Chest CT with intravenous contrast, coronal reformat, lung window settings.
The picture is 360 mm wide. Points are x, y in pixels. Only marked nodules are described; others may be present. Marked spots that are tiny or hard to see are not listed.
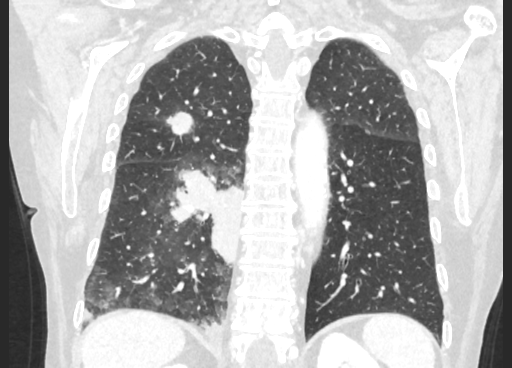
On this image: There is a solid pulmonary nodule in the right lung, measuring about 20 by 17 mm. Position: (182, 122).